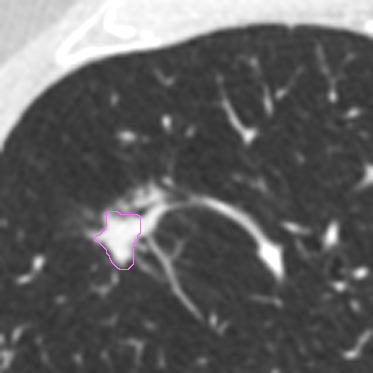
CT of the lungs, enlarged axial slice, lung window settings.
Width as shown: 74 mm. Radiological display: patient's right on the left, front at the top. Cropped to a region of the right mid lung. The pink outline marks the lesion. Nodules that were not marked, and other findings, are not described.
Description: Irregularly shaped solid pulmonary nodule in the right mid zone, away from the chest wall, about 1.1 x 0.9 cm.